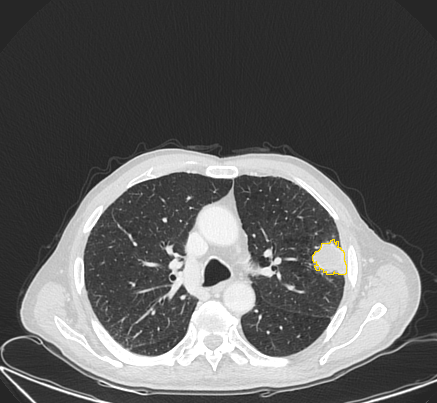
Chest CT with intravenous contrast, axial slice, lung window (level -500, width 1500 HU).
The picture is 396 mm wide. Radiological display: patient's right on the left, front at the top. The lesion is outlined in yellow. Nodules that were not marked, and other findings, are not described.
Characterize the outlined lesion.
Solid mass in the left upper lobe, about 33 x 30 mm.